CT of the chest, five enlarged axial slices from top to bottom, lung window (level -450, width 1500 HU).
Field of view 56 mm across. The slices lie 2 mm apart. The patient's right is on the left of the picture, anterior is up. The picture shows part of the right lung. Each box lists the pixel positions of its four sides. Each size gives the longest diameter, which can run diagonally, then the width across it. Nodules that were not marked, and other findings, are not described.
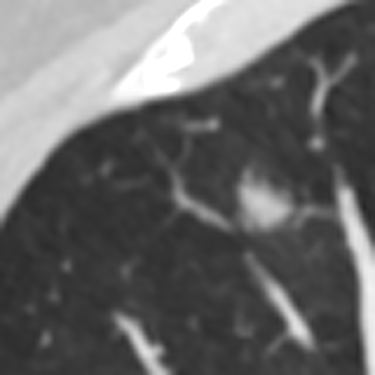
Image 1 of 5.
Solid nodule in the right lung, about 6 x 4 mm. It is larger on the slices below. Location on the image: left=249, top=197, right=285, bottom=224.
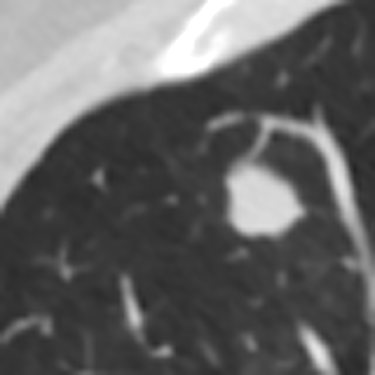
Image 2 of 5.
A solid nodule is seen in the right lung, away from the chest wall; it measures about 11 x 10 mm on this slice. It is dense throughout, with no ground-glass part. Location on the image: left=234, top=169, right=299, bottom=233.
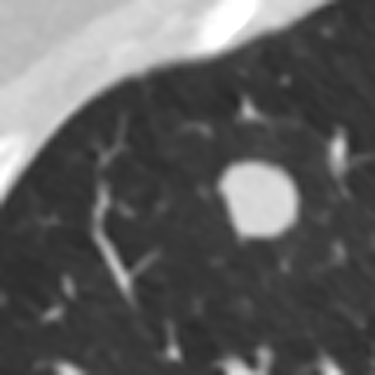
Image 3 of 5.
There is a solid nodule in the right lung, away from the chest wall, measuring about 12 x 10 mm. Location on the image: left=230, top=169, right=294, bottom=238.
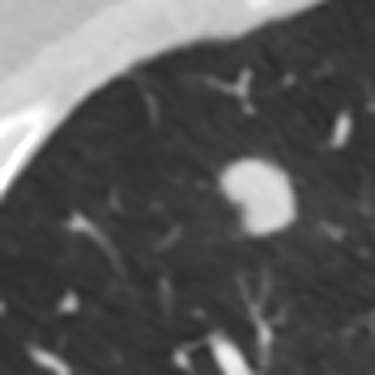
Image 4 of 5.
This slice shows a solid nodule of about 12 x 10 mm in the right lung, surrounded by aerated lung. Its bounding box is left=230, top=164, right=294, bottom=233.
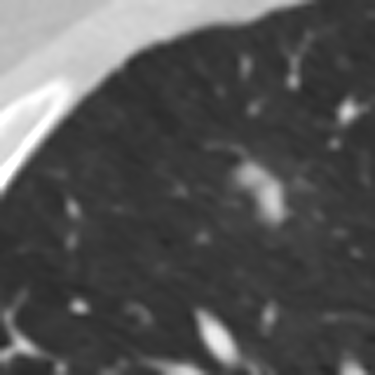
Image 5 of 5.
A solid nodule is seen in the right lung; it measures about 10 x 5 mm on this slice. It is larger on the slices above. Its bounding box is left=239, top=169, right=290, bottom=224.
Summary: Solid nodule in the right lung, up to 12 mm on these images.